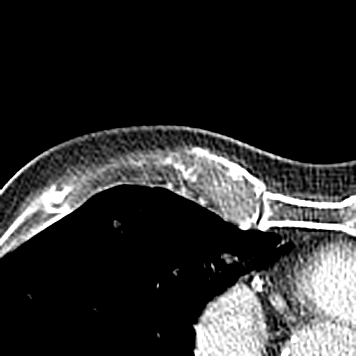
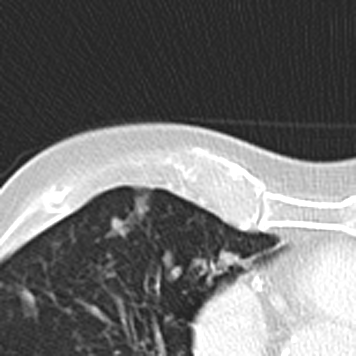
CT of the lungs, magnified transverse slice, mediastinal window, then lung window.
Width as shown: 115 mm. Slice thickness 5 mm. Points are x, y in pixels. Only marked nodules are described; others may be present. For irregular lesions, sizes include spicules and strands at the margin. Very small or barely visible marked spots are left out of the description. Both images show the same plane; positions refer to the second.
- Findings: This slice shows at least five nodules. (1) Nodule, 10 x 7 mm, subpleural, at (28, 299). (2) Irregular nodule or cluster of touching nodules, 7 x 4 mm, away from the chest wall, at (109, 260). (3) 19 x 8 mm cluster of touching nodules or irregular nodule, at (142, 206). (4) Cluster of touching nodules or irregular nodule, 10 x 5 mm, away from the chest wall, at (168, 256). (5) Cluster of touching nodules or irregular nodule, 18 x 7 mm, at (226, 261).
- Impression: Multiple pulmonary nodules, up to 19 mm here.